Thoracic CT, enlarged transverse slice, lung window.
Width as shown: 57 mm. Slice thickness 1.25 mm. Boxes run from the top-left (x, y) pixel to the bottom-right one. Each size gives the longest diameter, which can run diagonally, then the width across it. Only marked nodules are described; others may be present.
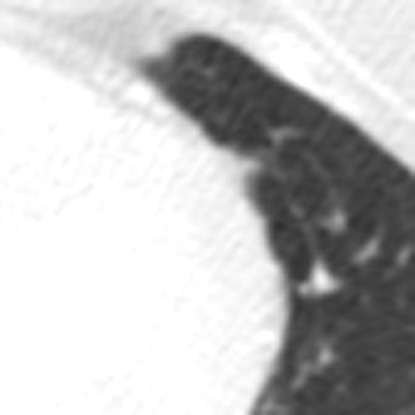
- Findings: This slice shows a nodule of about 6 x 4 mm in the lung.
- Position: (229, 153) to (265, 190).